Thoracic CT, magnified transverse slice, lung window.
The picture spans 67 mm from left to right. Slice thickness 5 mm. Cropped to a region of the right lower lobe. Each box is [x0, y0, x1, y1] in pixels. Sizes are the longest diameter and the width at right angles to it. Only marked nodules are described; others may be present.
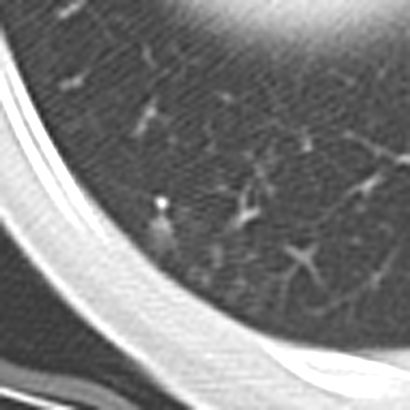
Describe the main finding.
There is a nodule in the right lower lobe, measuring about 0.8 x 0.5 cm.
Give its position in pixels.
It lies within [151, 213, 176, 258].